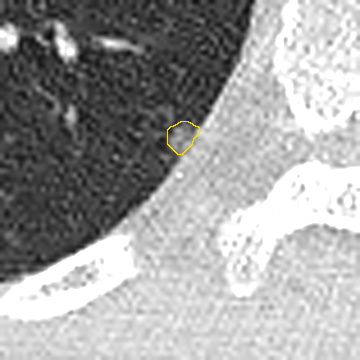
CT of the chest, magnified transverse slice, lung window settings.
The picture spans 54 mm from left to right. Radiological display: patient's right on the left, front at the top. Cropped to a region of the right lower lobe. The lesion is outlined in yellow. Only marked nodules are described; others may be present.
There is a solid pulmonary nodule in the right lower lobe, measuring about 5 mm.